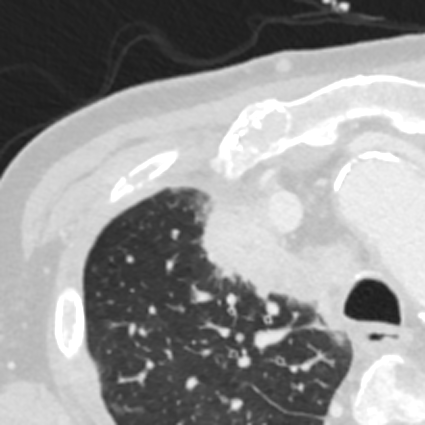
CT of the lungs, series of four magnified axial images, cranial to caudal, lung window (level -450, width 1500 HU).
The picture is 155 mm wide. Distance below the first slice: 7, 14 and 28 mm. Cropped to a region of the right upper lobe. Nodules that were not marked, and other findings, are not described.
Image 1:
Solid mass in the right upper lobe, about 53 x 23 mm.
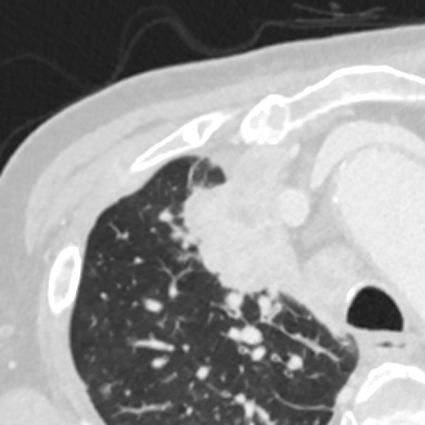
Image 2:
This slice shows a solid mass of about 54 x 46 mm in the right upper lobe.
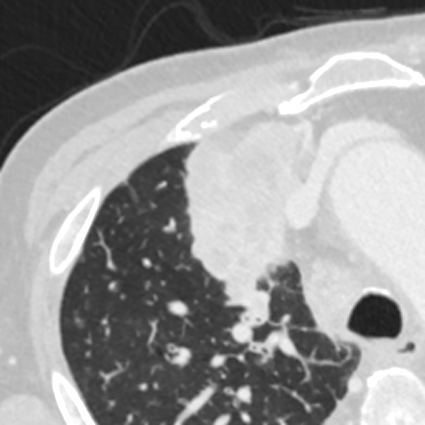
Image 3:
There is a solid mass in the right upper lobe, measuring about 72 x 42 mm. It is of uniform soft-tissue density and hides the vessels within it.
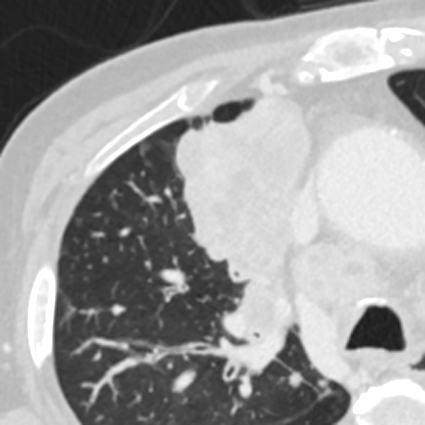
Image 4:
There is a solid mass in the right upper lobe, measuring about 88 x 50 mm.
Summary: Solid mass in the right upper lobe, up to 88 mm on these images.